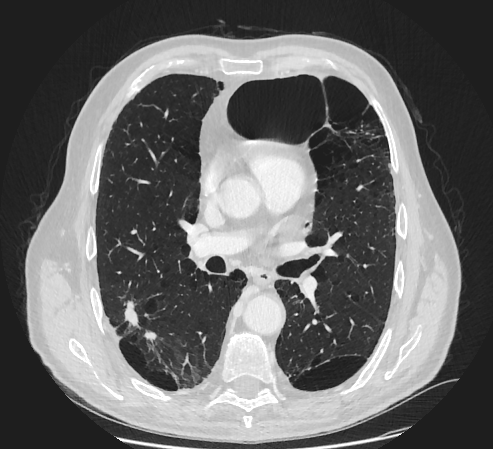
CT of the chest, transverse slice, lung window (level -450, width 1500 HU).
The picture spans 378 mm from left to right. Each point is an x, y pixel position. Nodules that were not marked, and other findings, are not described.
On this image: This slice shows two pulmonary nodules. (1) 24 x 12 mm solid nodule in the right mid zone, posteriorly, close to the pleura, at (131, 316). (2) Solid nodule, 10 x 10 mm, in the mid zone of the right lung, posterior, close to the pleura, at (150, 335).
Summary: Two pulmonary nodules in the right lung, the largest 24 mm on this slice.